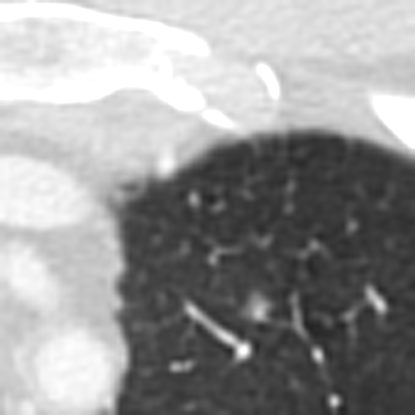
Thoracic CT, series of seven enlarged axial images, cranial to caudal, lung window.
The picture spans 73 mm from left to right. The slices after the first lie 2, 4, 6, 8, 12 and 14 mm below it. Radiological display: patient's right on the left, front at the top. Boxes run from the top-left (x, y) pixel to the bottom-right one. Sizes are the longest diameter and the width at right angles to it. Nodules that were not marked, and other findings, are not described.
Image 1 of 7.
Solid nodule in the lung, about 6 mm. This slice passes near its upper edge. Its bounding box is (241, 293) to (272, 326).
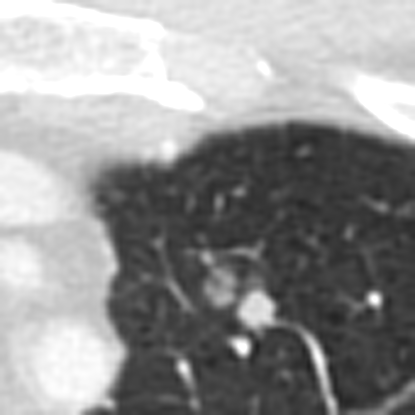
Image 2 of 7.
Solid nodule in the lung, about 14 x 7 mm. It is larger on the slices below. Its bounding box is (210, 273) to (277, 331).
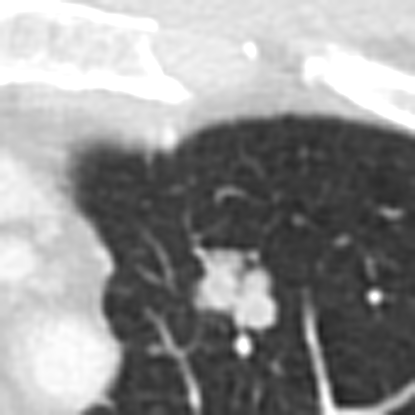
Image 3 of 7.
This slice shows a solid nodule of about 17 x 14 mm in the lung, away from the chest wall. Location on the image: (196, 254) to (277, 331).
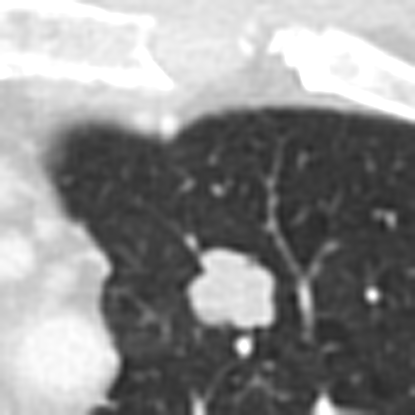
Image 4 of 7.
This slice shows a solid nodule of about 16 x 14 mm in the lung, surrounded by aerated lung. It is dense throughout, with no ground-glass part. Position: (191, 254) to (277, 331).
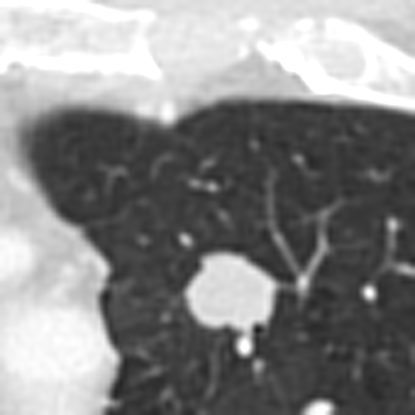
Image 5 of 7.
This slice shows a solid nodule of about 16 x 14 mm in the lung, surrounded by aerated lung. Its bounding box is (190, 256) to (277, 331).
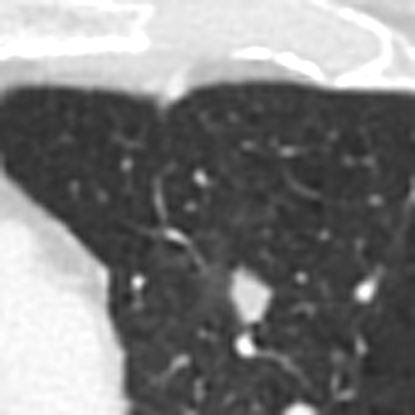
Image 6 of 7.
Solid nodule in the lung, about 9 x 7 mm. It is larger on the slices above. Location on the image: (234, 275) to (272, 326).
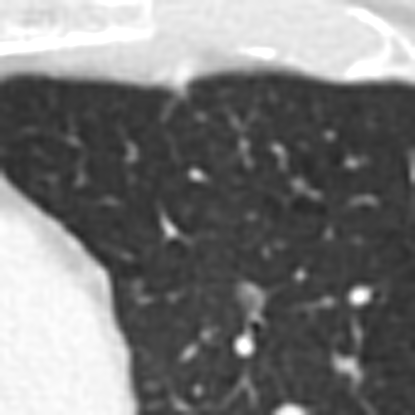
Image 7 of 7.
A solid nodule is seen in the lung; it measures about 9 x 6 mm on this slice. It is larger on the slices above. Position: (239, 279) to (268, 326).
Impression: Solid nodule in the lung. It is 16 x 14 mm at its widest and spans 15 mm craniocaudally.